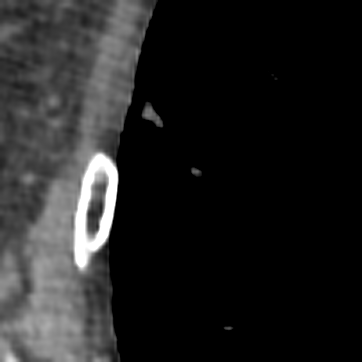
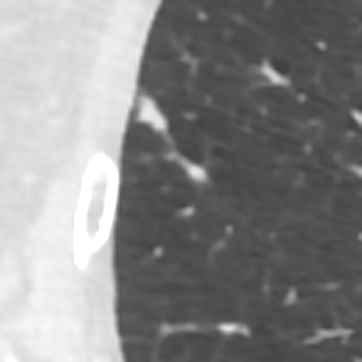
CT of the chest, magnified transverse slice, mediastinal window, then lung window.
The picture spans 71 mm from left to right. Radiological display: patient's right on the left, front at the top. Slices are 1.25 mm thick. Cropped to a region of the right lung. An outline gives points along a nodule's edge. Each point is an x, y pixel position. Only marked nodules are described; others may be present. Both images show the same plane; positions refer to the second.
{"findings": "A solid nodule is seen in the right lung; it measures about 0.6 x 0.4 cm on this slice.", "appearance": "It is dense throughout, with no ground-glass part.", "position": "(145, 101) (140, 119) (164, 130) (167, 123) (156, 105)."}